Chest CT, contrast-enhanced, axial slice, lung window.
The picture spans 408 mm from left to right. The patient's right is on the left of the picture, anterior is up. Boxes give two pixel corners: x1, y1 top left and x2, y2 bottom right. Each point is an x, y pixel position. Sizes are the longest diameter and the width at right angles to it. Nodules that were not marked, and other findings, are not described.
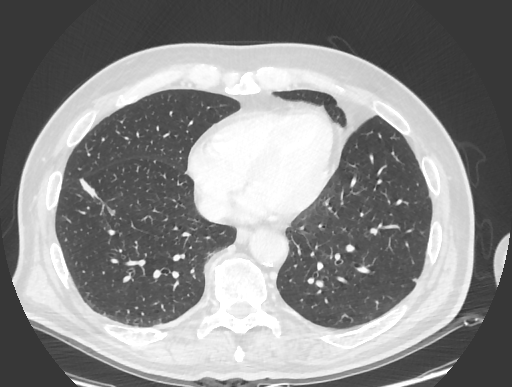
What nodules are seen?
Two nodules are seen on this slice. (1) Solid nodule, 7 x 4 mm, in the right lung, surrounded by aerated lung, within x1=108 y1=208 x2=115 y2=215. (2) 5 mm nodule in the left lung, posterior, abutting the pleura, at (415, 279).